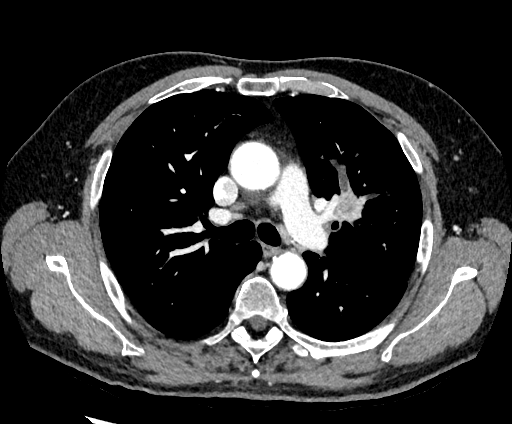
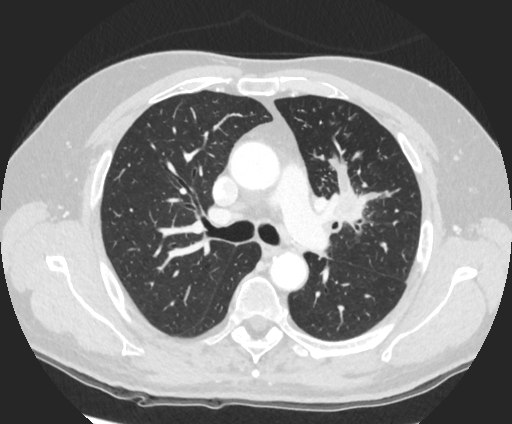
Thoracic CT with intravenous contrast, transverse slice, mediastinal window, then lung window.
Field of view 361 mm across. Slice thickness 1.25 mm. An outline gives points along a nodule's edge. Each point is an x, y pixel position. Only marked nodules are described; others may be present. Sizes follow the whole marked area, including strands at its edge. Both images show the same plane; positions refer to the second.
Description: There is a solid mass in the left lung, measuring about 50 by 35 mm. It is of soft-tissue attenuation, about 100 HU. Outline: 330,159 330,163 337,170 341,190 341,201 335,214 353,226 355,221 361,219 364,205 380,194 369,193 358,198 351,187 345,165 336,159.
Conclusion: Left lung: solid mass, 50 mm.